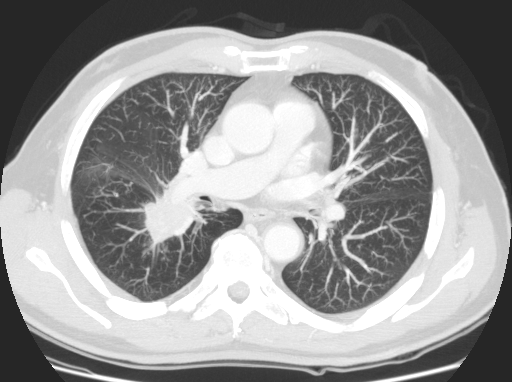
Chest CT, 9 mm axial MIP, lung window (level -500, width 1500 HU).
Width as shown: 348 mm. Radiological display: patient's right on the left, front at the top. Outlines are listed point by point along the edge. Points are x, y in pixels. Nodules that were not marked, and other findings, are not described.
{"findings": "This projection shows a solid mass of about 42 by 32 mm in the right lung.", "position": "195,205 172,192 164,195 162,200 156,197 156,201 146,203 144,211 150,237 149,246 163,242 173,235 181,235 189,227 195,214.", "impression": "Right lung: solid mass, 42 mm."}